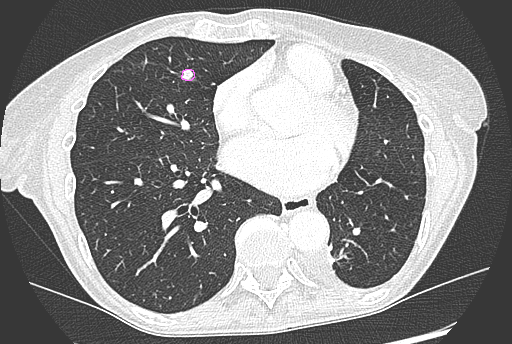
Chest CT, transverse slice, lung window.
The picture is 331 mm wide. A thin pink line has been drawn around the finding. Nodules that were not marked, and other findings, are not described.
{"findings": "A solid nodule is seen in the right lung, anterior, away from the chest wall; it measures about 8 mm on this slice.", "appearance": "It is of uniform soft-tissue density and hides the vessels within it.", "impression": "Right lung: solid nodule, mean diameter 7 mm."}